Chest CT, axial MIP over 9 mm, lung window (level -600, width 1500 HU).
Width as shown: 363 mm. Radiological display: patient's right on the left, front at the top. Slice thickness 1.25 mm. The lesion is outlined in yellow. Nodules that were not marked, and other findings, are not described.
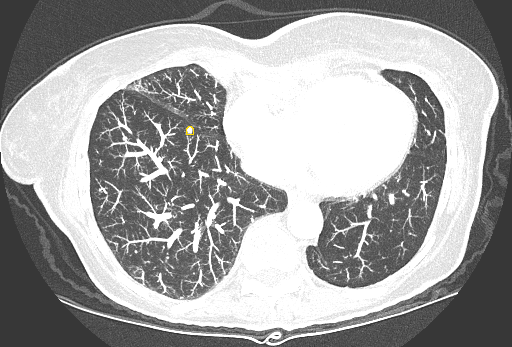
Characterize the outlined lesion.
Nodule in the right lower lung, anterior, about 5 mm.